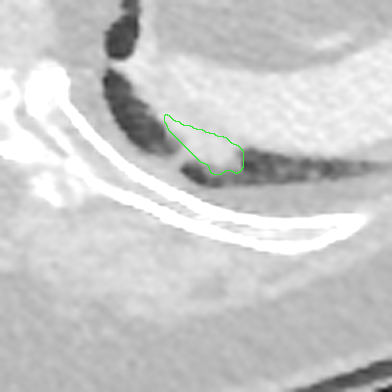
CT of the chest, transverse slice, magnified, lung window (level -450, width 1500 HU).
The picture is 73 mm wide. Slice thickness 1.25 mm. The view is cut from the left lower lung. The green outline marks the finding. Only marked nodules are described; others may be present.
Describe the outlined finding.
A solid nodule is seen in the left lower zone; it measures about 17 x 6 mm on this slice.
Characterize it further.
It is of uniform soft-tissue density and hides the vessels within it.